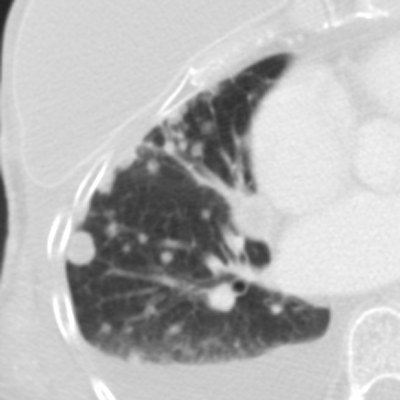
Chest CT, targeted axial image, lung window settings.
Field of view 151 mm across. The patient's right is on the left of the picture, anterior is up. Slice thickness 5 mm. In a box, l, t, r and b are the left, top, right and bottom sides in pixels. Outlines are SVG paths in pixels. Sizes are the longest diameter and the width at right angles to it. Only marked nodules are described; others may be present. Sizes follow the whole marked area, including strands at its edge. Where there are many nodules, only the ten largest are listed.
Findings: This slice shows many lesions. (1) Nodule, 15 x 13 mm, in contact with the chest wall pleura, within l=66, t=230, r=94, b=267. (2) Band-like opacity, 23 x 6 mm, outline M137 149L128 150L105 174L99 195L111 193L115 176L126 172L135 163L139 156Z. (3) Nodule, 6 x 4 mm, close to the pleura, within l=119, t=324, r=134, b=335. (4) 8 mm nodule, in contact with the chest wall pleura, within l=127, t=346, r=146, b=364. (5) Nodule, 6 x 4 mm, within l=142, t=307, r=155, b=320. (6) 6 mm nodule, away from the chest wall, within l=160, t=250, r=171, b=265. (7) 7 x 4 mm nodule, within l=162, t=323, r=179, b=335. (8) 34 x 22 mm group of merging nodules or irregular mass, outline M220 83L191 96L165 116L162 151L174 156L178 149L189 150L198 159L204 157V143L191 146L185 135L190 127L181 120L191 104L210 105Z. (9) Nodule, 5 mm, within l=197, t=211, r=210, b=219. (10) Nodule, 6 mm, within l=200, t=121, r=212, b=136.
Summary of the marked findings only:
Multiple pulmonary lesions, up to 34 mm here.